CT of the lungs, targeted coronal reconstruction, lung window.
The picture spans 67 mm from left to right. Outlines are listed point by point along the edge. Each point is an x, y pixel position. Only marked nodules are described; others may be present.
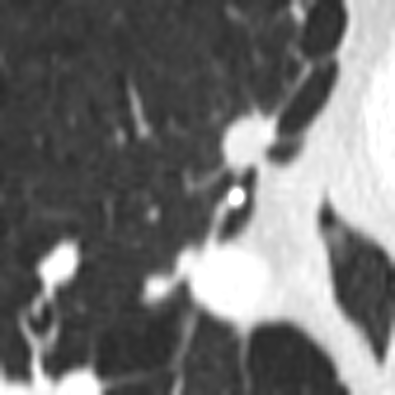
At least two nodules are seen on this plane. (1) Irregular nodule or cluster of touching nodules, 13 by 5 mm, outline (191, 244) (180, 250) (172, 276) (149, 281) (144, 295) (148, 305) (157, 305) (193, 268). (2) 11 by 9 mm solid nodule, outline (238, 118) (223, 144) (225, 155) (239, 170) (267, 163) (276, 120).